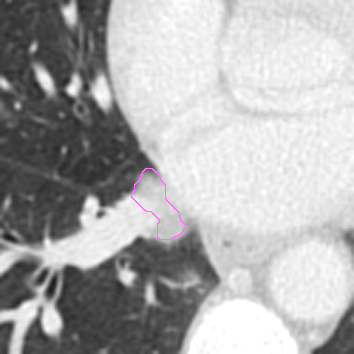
CT of the lungs, transverse slice, magnified, lung window.
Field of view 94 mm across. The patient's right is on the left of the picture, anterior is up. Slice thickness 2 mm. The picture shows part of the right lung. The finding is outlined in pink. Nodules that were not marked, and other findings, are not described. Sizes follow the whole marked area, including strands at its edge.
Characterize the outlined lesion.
There is an irregular nodule or cluster of touching nodules in the right lung, measuring about 19 x 10 mm.